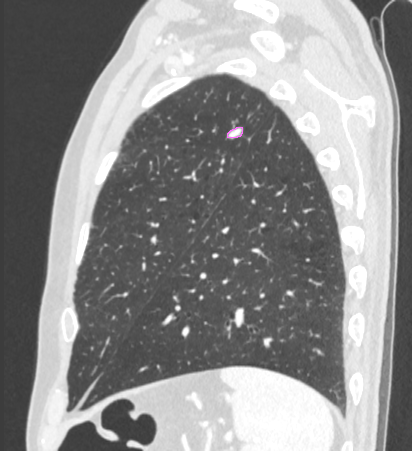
Thoracic CT, sagittal reformat, lung window (level -600, width 1600 HU).
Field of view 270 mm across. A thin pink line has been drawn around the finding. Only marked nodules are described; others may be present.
- Findings: Solid nodule in the upper zone, about 10 by 5 mm.
- Appearance: It is of uniform soft-tissue density and hides the vessels within it.